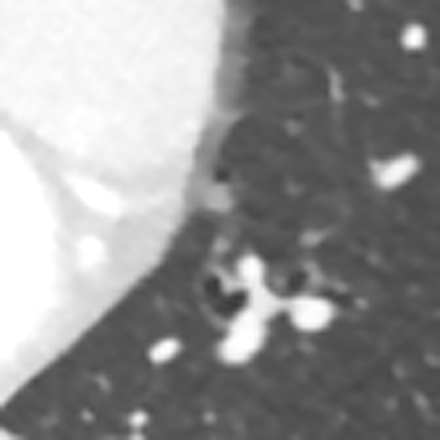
CT of the lungs, targeted transverse slice, lung window settings.
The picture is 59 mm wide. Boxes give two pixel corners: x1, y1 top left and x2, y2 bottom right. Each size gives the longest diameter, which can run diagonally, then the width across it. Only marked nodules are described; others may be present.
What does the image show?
A nodule is seen in the lung; it measures about 0.4 x 0.4 cm on this slice.
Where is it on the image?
Location on the image: x1=199 y1=189 x2=229 y2=219.